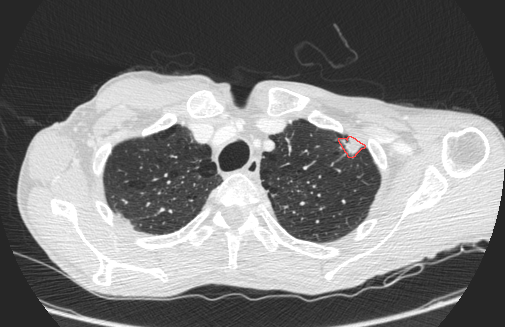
Thoracic CT with intravenous contrast, axial slice, lung window (level -500, width 1500 HU).
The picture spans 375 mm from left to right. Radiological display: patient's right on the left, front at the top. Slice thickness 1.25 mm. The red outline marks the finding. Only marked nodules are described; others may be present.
There is a solid nodule in the left upper lobe, anterior, measuring about 20 by 14 mm.